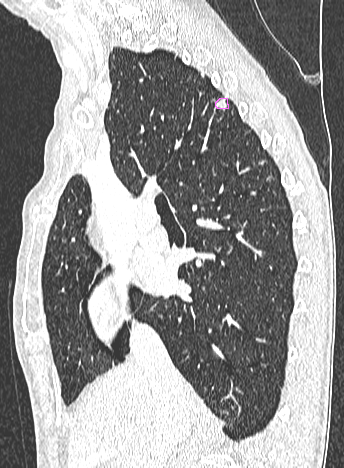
Thoracic CT, contrast-enhanced, sagittal reformatted image, lung window (level -600, width 1500 HU).
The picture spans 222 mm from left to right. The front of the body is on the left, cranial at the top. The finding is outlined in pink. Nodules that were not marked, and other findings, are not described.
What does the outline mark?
This plane shows a solid nodule of about 8 mm in the upper lung, posteriorly.
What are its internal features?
It is of uniform soft-tissue density and hides the vessels within it.